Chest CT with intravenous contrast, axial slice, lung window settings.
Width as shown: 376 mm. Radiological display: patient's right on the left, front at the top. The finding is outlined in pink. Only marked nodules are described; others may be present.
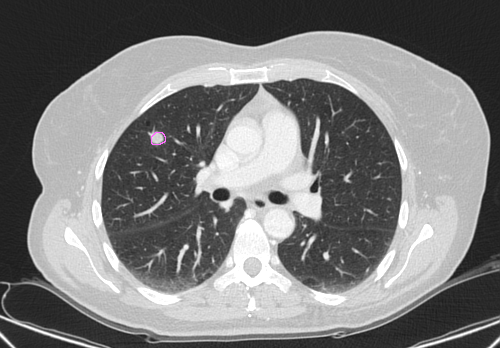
Description: There is a solid nodule in the right mid lung, anteriorly, measuring about 10 by 8 mm.